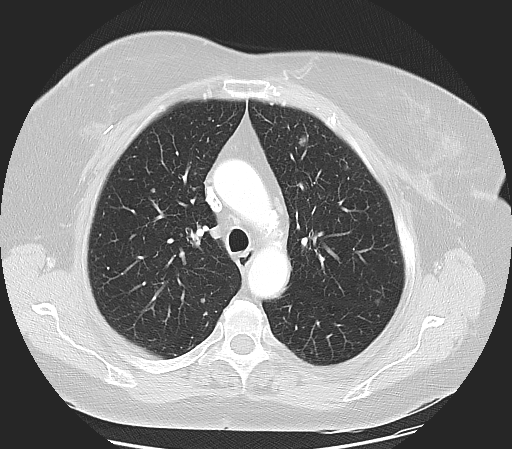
CT of the lungs, contrast-enhanced, axial image at the level of the upper lung zones, lung window (level -500, width 1500 HU).
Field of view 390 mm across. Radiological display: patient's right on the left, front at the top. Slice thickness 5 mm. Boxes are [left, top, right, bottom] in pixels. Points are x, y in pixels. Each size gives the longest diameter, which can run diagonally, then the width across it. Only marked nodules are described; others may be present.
FINDINGS: Four nodules are seen on this slice. (1) Pulmonary nodule, 5 mm, in the right upper lung, surrounded by aerated lung, at (153, 189). (2) Pulmonary nodule, 4 mm, in the right upper lung, posteriorly, surrounded by aerated lung, at (203, 301). (3) 11 by 9 mm pulmonary nodule in the right upper lung, against the mediastinum or hilum, within [210, 226, 220, 239]. (4) Pulmonary nodule, 8 by 5 mm, in the upper zone of the left lung, anteriorly, within [299, 138, 306, 147].
Summary: Multiple pulmonary nodules in both lungs, up to 11 mm here.